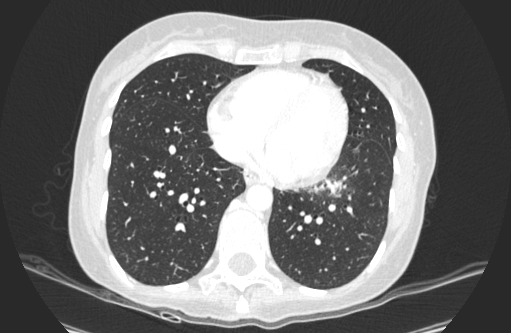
Thoracic CT, contrast-enhanced, axial slice at the level of the lower lung zones, lung window settings.
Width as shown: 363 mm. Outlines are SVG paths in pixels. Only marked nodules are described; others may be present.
- Findings: This slice shows a solid pulmonary nodule of about 10 x 8 mm in the left lower lobe.
- Position: Its outline runs through M327 181L329 184L328 187H330L334 192L335 188L340 184V182H338L333 186Z.